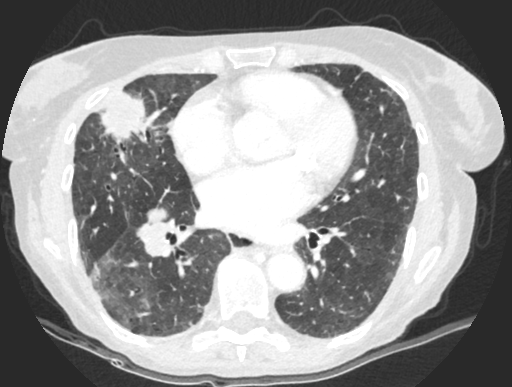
CT of the lungs, contrast-enhanced, transverse slice, lung window.
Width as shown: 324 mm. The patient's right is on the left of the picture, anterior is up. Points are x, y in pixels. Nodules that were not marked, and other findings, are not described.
{"findings": "Solid mass in the right lung, anteriorly, abutting the pleura, about 3.3 x 2.8 cm.", "position": "It lies at (124, 114)."}